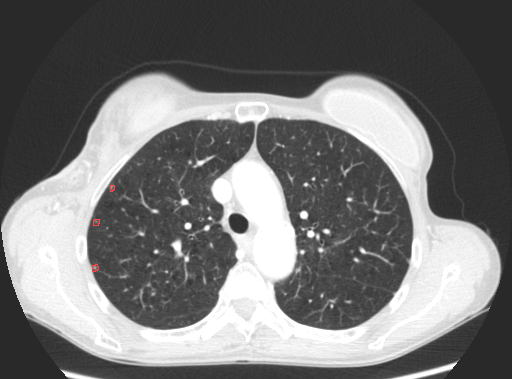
Thoracic CT, contrast-enhanced, axial slice, lung window.
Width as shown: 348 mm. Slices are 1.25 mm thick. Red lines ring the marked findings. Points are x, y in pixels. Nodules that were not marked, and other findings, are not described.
Description: This slice shows three pulmonary nodules. (1) 4 mm lung nodule in the right upper zone, abutting the pleura, at (94, 267). (2) Lung nodule, 4 mm, in the right upper lung, peripheral, at (96, 222). (3) 3 mm lung nodule in the upper zone of the right lung, at (112, 187).
Summary: Three pulmonary nodules in the right lung, the largest 4 mm on this slice.